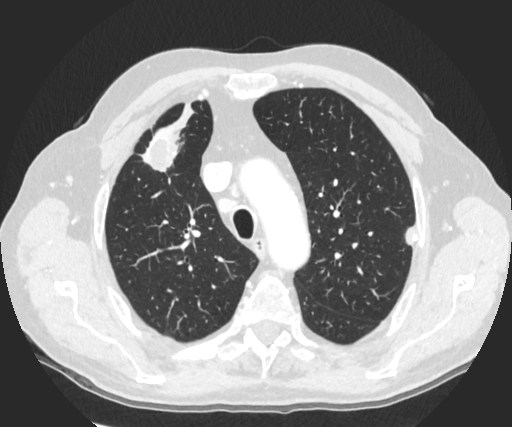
CT of the chest, contrast-enhanced, whole-chest slice followed by magnified views.
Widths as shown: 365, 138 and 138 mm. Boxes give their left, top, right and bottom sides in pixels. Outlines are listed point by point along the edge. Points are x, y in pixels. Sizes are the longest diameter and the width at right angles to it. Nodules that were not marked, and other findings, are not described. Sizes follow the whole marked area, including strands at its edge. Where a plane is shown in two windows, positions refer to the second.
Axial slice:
There is an irregularly shaped solid mass in the right upper lobe, anterior, measuring about 53 by 21 mm. Its edge follows (189, 104) (176, 123) (156, 134) (143, 157) (157, 170) (165, 171) (176, 156) (178, 146) (175, 142) (179, 139) (178, 133) (193, 113).
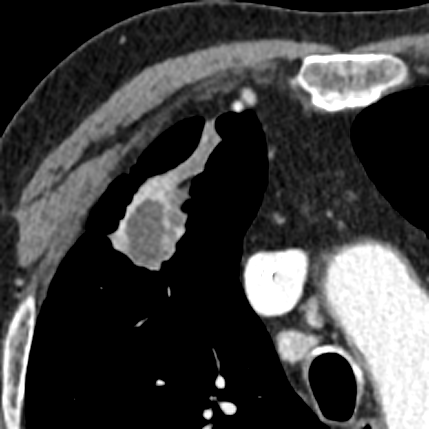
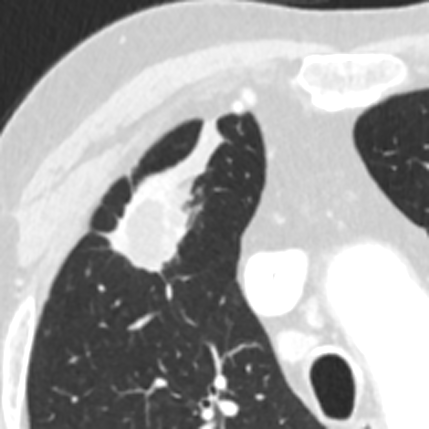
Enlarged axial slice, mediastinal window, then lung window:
It measures about 53 by 21 mm on this slice. It is of uniform soft-tissue density and hides the vessels within it. On the soft-tissue window it remains visible, about 50 HU. Its edge follows (213, 122) (206, 124) (185, 163) (139, 189) (111, 239) (143, 269) (159, 271) (185, 237) (189, 187) (222, 142).
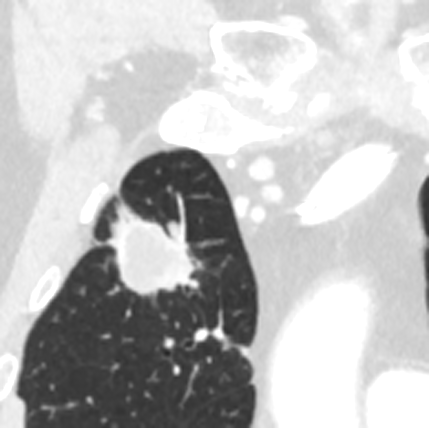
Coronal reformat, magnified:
The mass measures about 29 by 23 mm here. Location on the image: left=116, top=217, right=191, bottom=291.
Summary: Solid mass in the right upper lobe. It has a volume of about 8 mL and a craniocaudal extent of 25 mm.